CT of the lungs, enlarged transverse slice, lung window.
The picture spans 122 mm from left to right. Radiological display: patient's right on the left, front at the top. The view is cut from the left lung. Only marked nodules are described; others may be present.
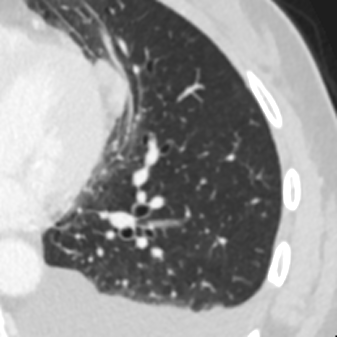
This slice shows a solid lung mass of about 23 by 10 mm in the left lung. It is larger on the slices above.